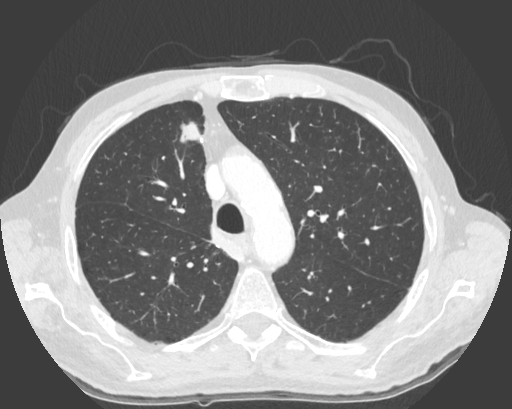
Chest CT, contrast-enhanced, axial slice, lung window.
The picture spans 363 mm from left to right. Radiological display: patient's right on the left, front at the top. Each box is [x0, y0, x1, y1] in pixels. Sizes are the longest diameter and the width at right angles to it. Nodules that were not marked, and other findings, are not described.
- Findings: A solid nodule is seen in the right upper lobe, anterior, abutting the mediastinal or hilar structures; it measures about 18 by 17 mm on this slice.
- Position: Its bounding box is [180, 121, 201, 143].
- Impression: 18 mm solid nodule in the right upper lobe.